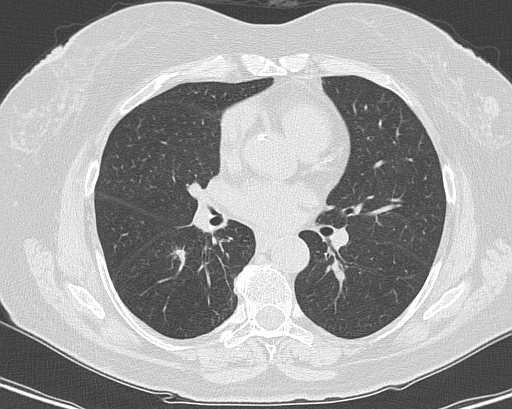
CT of the chest, transverse slice through the mid lungs, lung window settings.
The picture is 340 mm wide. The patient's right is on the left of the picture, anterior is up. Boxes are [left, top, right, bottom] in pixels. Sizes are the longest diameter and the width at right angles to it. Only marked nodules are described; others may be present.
This slice shows a solid nodule of about 10 by 9 mm in the right mid lung. It lies within [173, 250, 185, 262].